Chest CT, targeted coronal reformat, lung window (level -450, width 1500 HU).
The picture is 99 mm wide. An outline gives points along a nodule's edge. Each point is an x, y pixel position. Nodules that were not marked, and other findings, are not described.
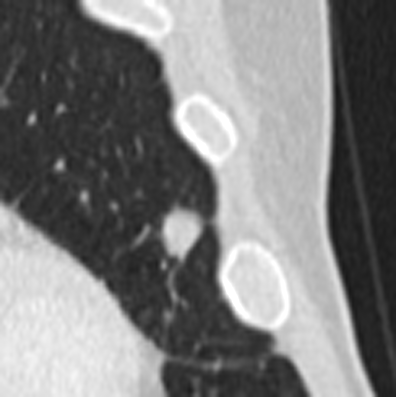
{"findings": "A solid nodule is seen in the lung; it measures about 1.3 x 1.1 cm on this plane.", "position": "174,205 162,237 167,251 184,256 200,238 203,218 196,209.", "impression": "1.3 cm solid nodule in the lung."}